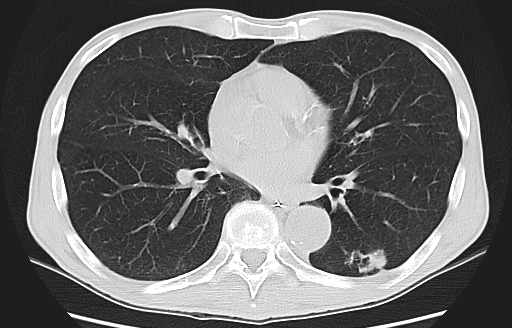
Chest CT, five axial slices from top to bottom, lung window settings.
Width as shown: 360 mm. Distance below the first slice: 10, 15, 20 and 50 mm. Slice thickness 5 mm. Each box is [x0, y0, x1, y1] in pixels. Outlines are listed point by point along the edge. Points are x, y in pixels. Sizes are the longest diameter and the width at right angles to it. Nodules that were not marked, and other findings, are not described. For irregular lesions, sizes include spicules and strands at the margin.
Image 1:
A mass is seen in the left lung, posteriorly; it measures about 27 by 16 mm on this slice. Its outline runs through 347,262 356,263 359,266 360,271 364,272 370,269 379,269 385,261 385,256 383,251 376,253 374,256 366,256 355,251 350,256 350,261.
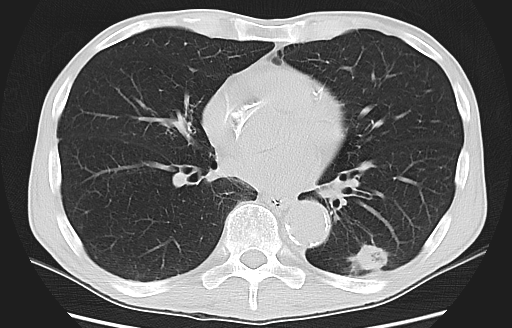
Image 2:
About 29 by 22 mm here. Its outline runs through 385,254 379,249 365,245 355,254 353,258 346,258 350,262 353,268 353,272 355,274 360,274 363,268 377,269 386,264.
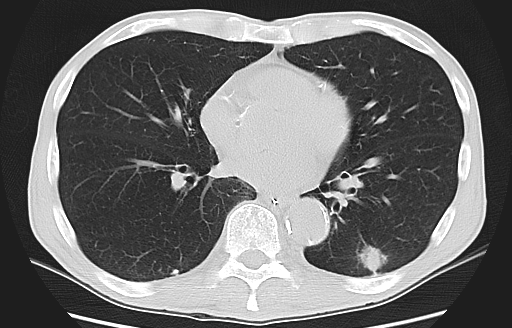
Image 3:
At this level it is about 22 by 17 mm. Its outline runs through 357,250 357,255 369,271 384,266 384,255 376,247 363,246.
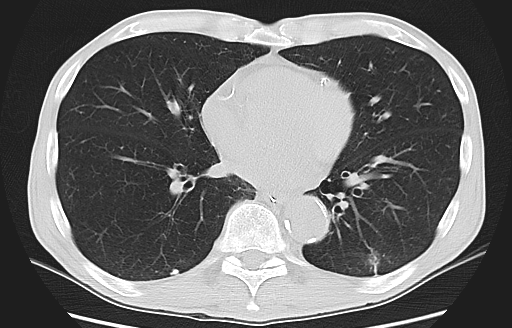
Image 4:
It measures about 13 by 8 mm on this slice. Location on the image: [367, 256, 379, 272].
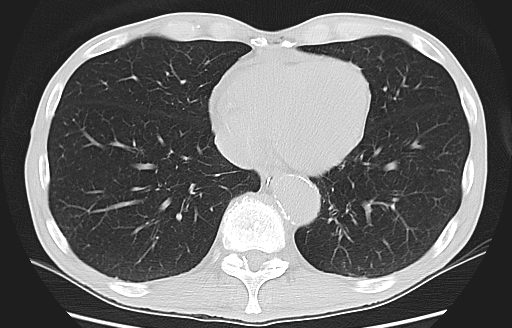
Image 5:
No nodule is marked on this slice.
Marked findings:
Mass in the left lung, up to 29 mm on these images.